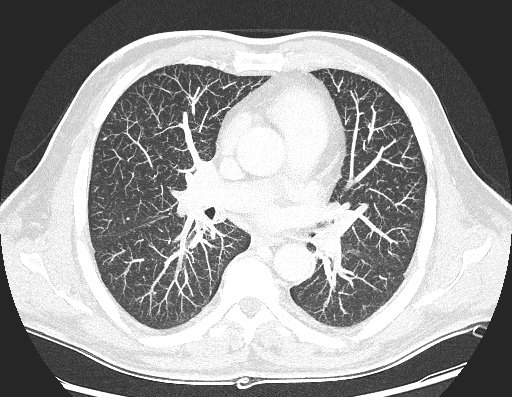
CT of the lungs, contrast-enhanced, axial MIP over 11 mm, lung window (level -500, width 1500 HU).
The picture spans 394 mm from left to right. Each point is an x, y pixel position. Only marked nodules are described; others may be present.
This projection shows a nodule of about 3 mm in the right lung. Position: (128, 219).